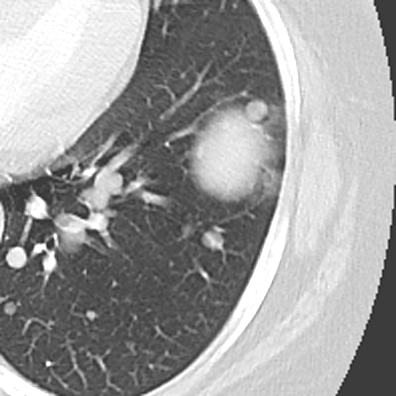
CT of the chest, targeted axial slice, lung window settings.
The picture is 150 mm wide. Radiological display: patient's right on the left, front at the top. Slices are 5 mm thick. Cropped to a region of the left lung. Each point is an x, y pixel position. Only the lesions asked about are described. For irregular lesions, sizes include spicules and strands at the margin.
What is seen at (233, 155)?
Solid lung mass in the left lung, about 4.4 x 3.8 cm.
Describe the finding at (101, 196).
Group of merging nodules or irregular mass in the left lung, surrounded by aerated lung, about 3.6 x 1.7 cm.
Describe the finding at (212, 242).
Nodule in the left lung, about 0.9 x 0.8 cm.